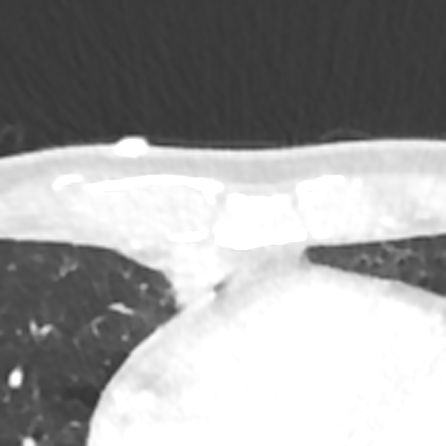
CT of the chest, series of seven magnified axial images, cranial to caudal, lung window.
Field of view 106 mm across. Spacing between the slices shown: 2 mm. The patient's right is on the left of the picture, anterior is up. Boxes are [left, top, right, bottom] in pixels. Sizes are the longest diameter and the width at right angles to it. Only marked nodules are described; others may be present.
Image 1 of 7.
There is a solid lung nodule, measuring about 16 x 13 mm. It lies within [176, 251, 233, 306].
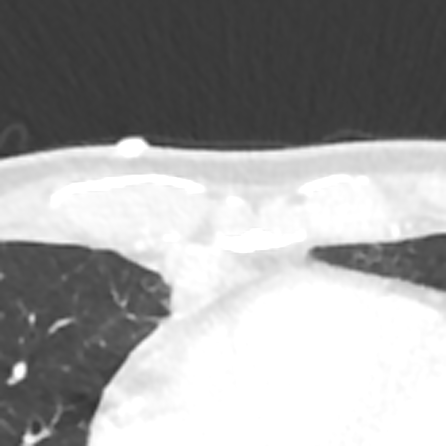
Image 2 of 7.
Solid lung nodule, about 18 x 14 mm. It is dense throughout, with no ground-glass part. Location on the image: [168, 249, 234, 307].
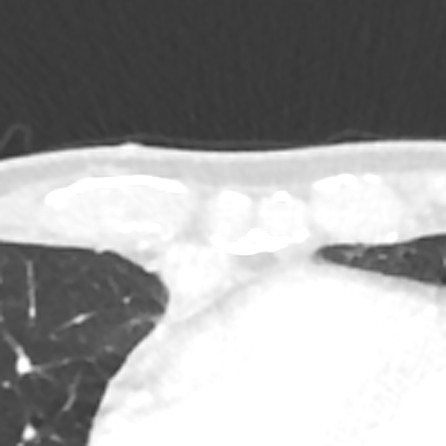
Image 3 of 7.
Ovoid solid lung nodule, about 20 x 14 mm. It lies within [165, 249, 231, 310].
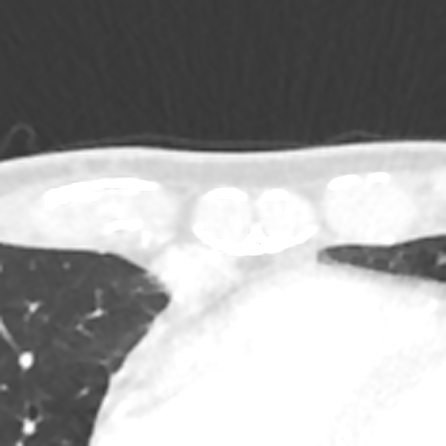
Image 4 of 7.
A solid lung nodule is seen; it measures about 19 x 15 mm on this slice. Position: [157, 246, 234, 304].
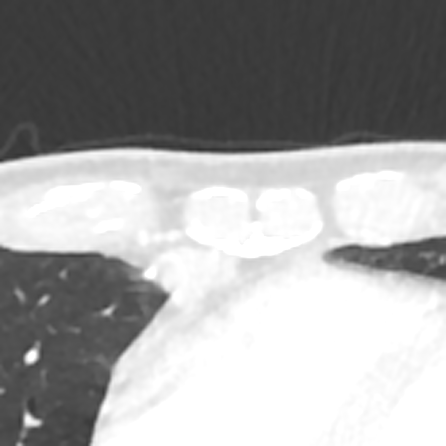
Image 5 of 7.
Solid lung nodule, about 23 x 15 mm. Position: [146, 249, 240, 307].
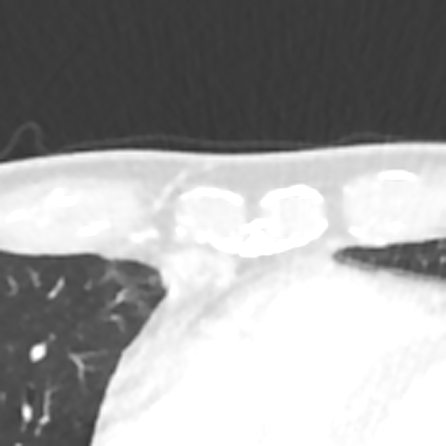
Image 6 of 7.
This slice shows a solid lung nodule of about 18 x 12 mm. Position: [154, 251, 226, 296].
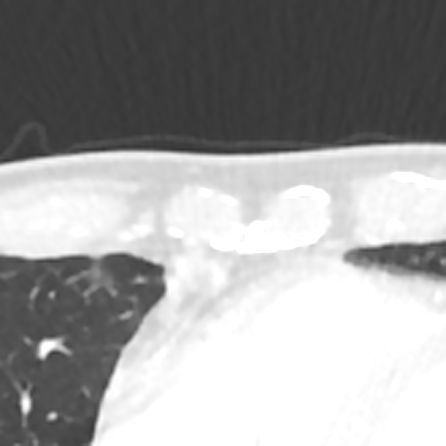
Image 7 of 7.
There is a solid lung nodule, measuring about 14 x 8 mm. Location on the image: [173, 257, 226, 294].
IMPRESSION: Solid lung nodule, up to 23 mm on these images.